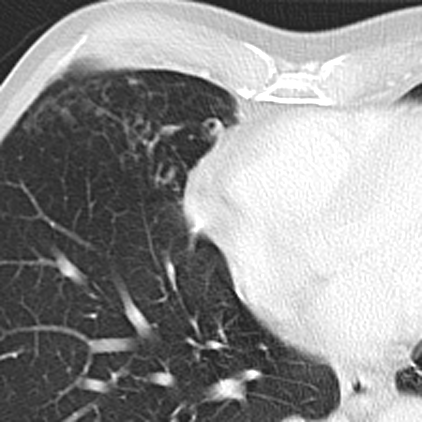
Chest CT, series of four magnified axial images, cranial to caudal, lung window (level -500, width 1500 HU).
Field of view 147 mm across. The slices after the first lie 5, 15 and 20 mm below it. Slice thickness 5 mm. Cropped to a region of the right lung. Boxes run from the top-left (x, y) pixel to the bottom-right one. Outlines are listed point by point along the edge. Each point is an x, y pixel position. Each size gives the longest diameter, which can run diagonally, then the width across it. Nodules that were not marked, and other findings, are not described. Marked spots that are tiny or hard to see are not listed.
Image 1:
This slice shows at least five nodules. (1) 0.4 x 0.3 cm lung nodule in the right lung, within (95, 109) to (104, 117). (2) 0.4 x 0.4 cm lung nodule in the right lung, within (129, 77) to (140, 87). (3) 0.6 x 0.3 cm lesion in the right lung, within (163, 126) to (180, 134). (4) Lung nodule, 0.5 x 0.3 cm, in the right lung, within (167, 167) to (175, 181). (5) 0.7 x 0.6 cm cluster of touching nodules or irregular nodule, within (206, 120) to (224, 136).
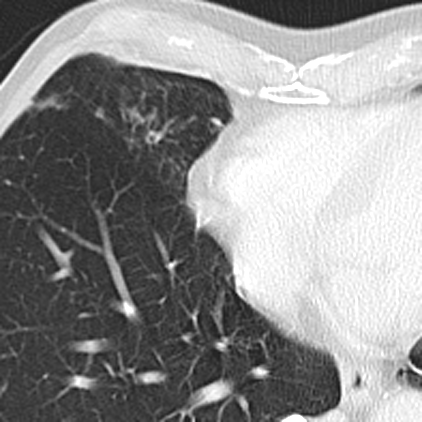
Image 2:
This slice shows at least four nodules. (1) Cluster of touching nodules or irregular nodule, 1.2 x 0.6 cm, in the right lung, outline 69,107 61,105 55,96 34,106 37,112 54,106. (2) Lung nodule, 0.5 x 0.4 cm, in the right lung, away from the chest wall, within (95, 109) to (107, 119). (3) 1.1 x 0.8 cm cluster of touching nodules or irregular nodule in the right lung, within (129, 105) to (158, 123). (4) Lesion, 0.7 x 0.4 cm, in the right lung, within (146, 129) to (162, 144).
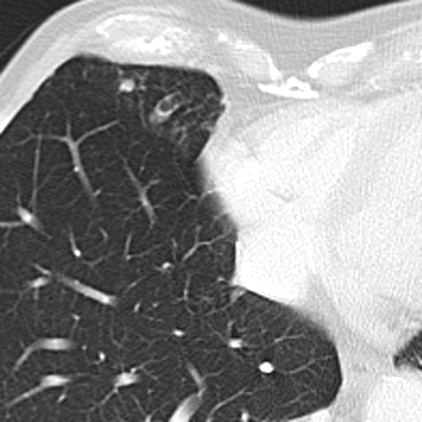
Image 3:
At least two nodules are seen on this slice. (1) 0.6 x 0.5 cm lesion in the right lung, within (118, 79) to (133, 91). (2) 0.9 x 0.6 cm lesion in the right lung, within (151, 104) to (175, 121).
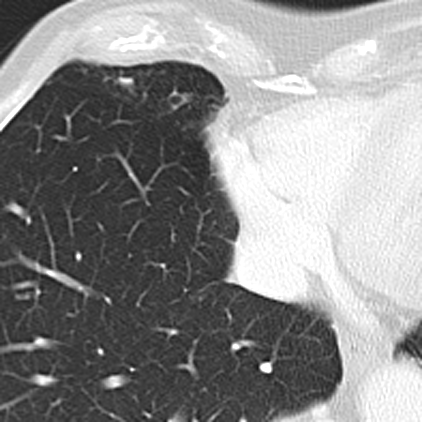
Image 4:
This slice shows at least two nodules. (1) Lesion, 0.6 x 0.3 cm, in the right lung, within (116, 77) to (134, 85). (2) Irregular nodule or cluster of touching nodules, 0.8 x 0.7 cm, in the right lung, within (169, 90) to (192, 110).
Summary: Multiple pulmonary nodules.